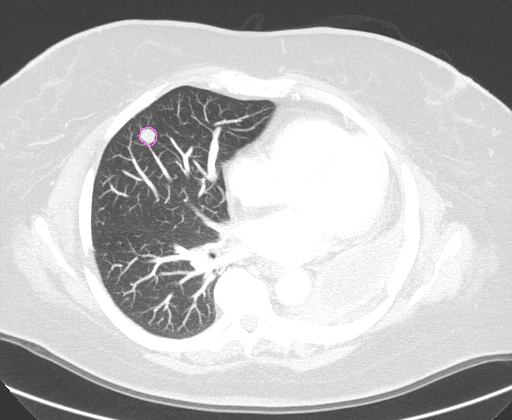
CT of the chest, axial MIP over 9 mm, lung window.
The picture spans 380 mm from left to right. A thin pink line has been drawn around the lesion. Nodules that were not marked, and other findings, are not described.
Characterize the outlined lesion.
This projection shows a solid nodule of about 14 x 12 mm in the right lung, anterior.